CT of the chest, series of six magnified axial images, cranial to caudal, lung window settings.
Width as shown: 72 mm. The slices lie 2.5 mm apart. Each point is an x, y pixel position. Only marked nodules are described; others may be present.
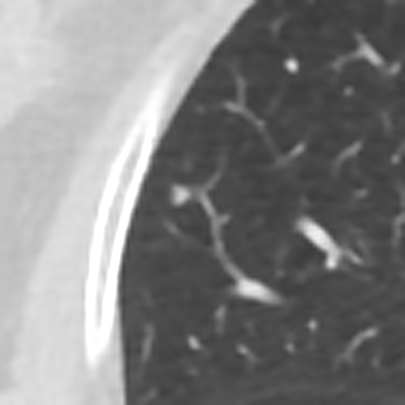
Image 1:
There is a solid nodule in the lung, measuring about 5 mm. It is larger on the slices below. Position: (181, 196).
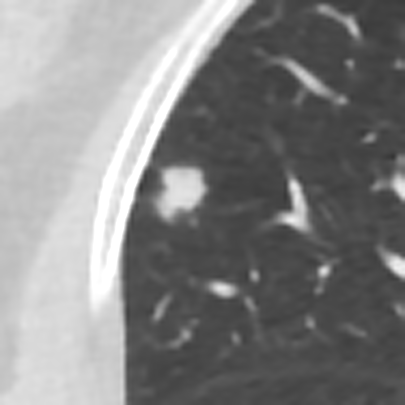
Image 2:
There is a solid nodule in the lung, measuring about 12 x 9 mm.
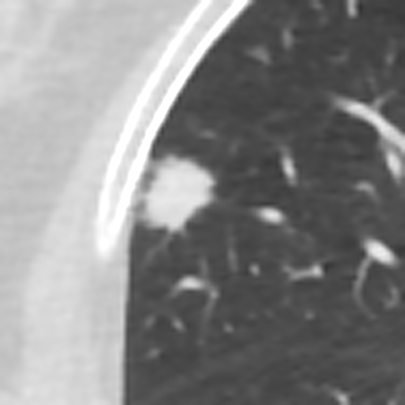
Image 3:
There is a solid nodule in the lung, in contact with the chest wall pleura, measuring about 16 x 12 mm. It is of uniform soft-tissue density and hides the vessels within it.
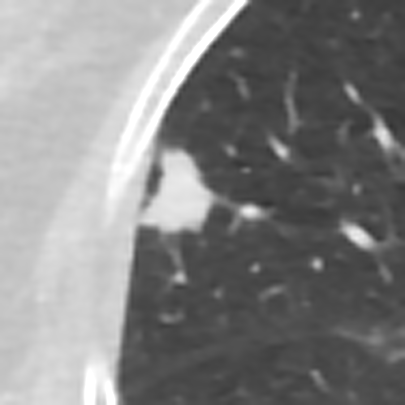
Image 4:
This slice shows a solid nodule of about 17 x 13 mm in the lung, abutting the pleura.
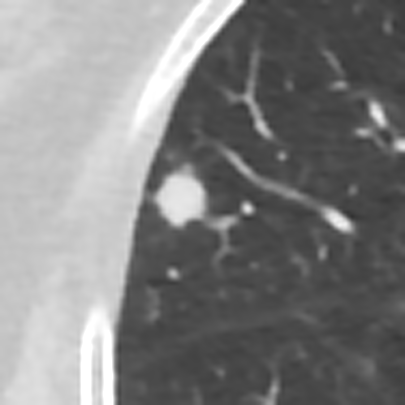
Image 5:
A solid nodule is seen in the lung; it measures about 12 x 9 mm on this slice.
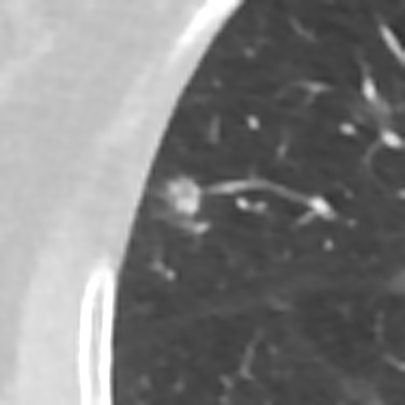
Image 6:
There is a solid nodule in the lung, measuring about 7 mm. This slice passes near its lower edge. It lies at (187, 195).
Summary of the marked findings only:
Solid nodule in the lung. It is 17 x 13 mm at its widest and spans 14 mm craniocaudally.